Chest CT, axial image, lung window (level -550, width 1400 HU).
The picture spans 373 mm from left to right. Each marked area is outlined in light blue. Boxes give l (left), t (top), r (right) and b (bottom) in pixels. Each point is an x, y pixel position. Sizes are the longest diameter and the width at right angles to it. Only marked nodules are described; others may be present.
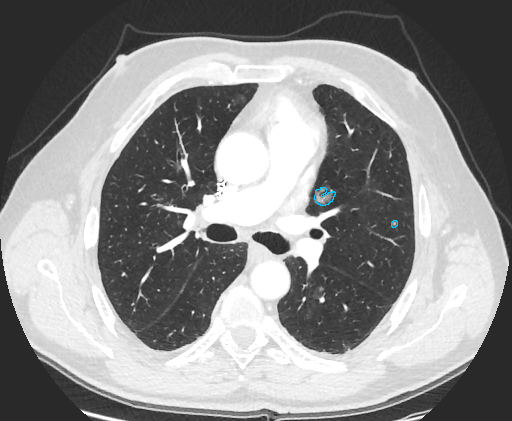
This slice shows at least two nodules. (1) 15 x 12 mm cluster of touching nodules or irregular nodule in the mid zone of the left lung, against the mediastinum or hilum, within l=315, t=188, r=334, b=204. (2) Nodule, 4 mm, in the left mid zone, at (394, 223).